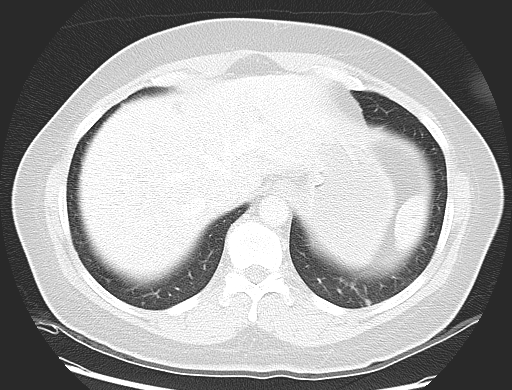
Chest CT with intravenous contrast, transverse slice, lung window.
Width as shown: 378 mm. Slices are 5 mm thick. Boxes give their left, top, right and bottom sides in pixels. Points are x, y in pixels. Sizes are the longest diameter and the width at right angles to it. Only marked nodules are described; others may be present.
- Findings: This slice shows two pulmonary nodules. (1) 0.4 x 0.3 cm nodule in the basal zone of the right lung, posteriorly, abutting the pleura, at (143, 303). (2) 0.6 x 0.4 cm nodule in the left basal lung, posteriorly, in contact with the chest wall pleura, within left=365, top=299, right=371, bottom=304.
- Impression: Two pulmonary nodules, one in each lung, the largest 0.6 cm on this slice.